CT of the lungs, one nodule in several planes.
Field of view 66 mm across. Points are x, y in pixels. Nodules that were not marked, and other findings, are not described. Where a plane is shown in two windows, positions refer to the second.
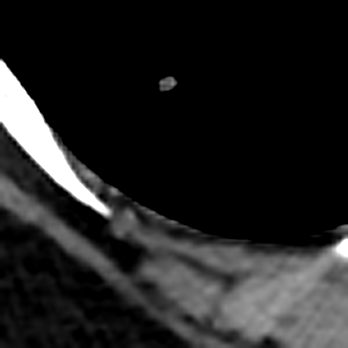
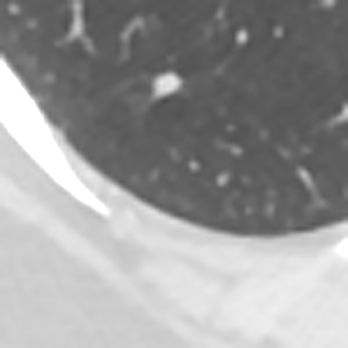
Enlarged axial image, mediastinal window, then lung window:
Nodule in the lung, away from the chest wall, about 0.6 x 0.5 cm. Location on the image: (171, 85).
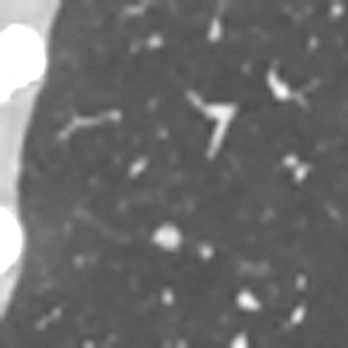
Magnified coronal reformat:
There is a nodule in the lung, measuring about 0.6 x 0.5 cm. Position: (167, 236).
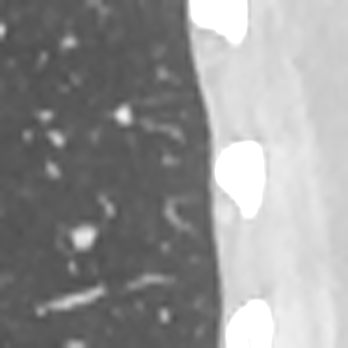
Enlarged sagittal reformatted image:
There is a nodule in the lung, measuring about 0.5 x 0.5 cm. Position: (87, 235).
Summary: Nodule in the lung. It measures 0.6 x 0.5 cm on its widest slice and 5 mm from top to bottom, volume about 93 mm³.